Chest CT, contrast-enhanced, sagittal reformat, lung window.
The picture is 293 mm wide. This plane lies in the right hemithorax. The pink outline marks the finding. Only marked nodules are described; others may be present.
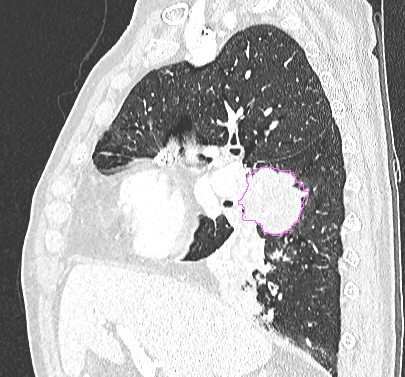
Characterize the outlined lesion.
Solid lung mass in the mid zone of the right lung, about 50 x 50 mm.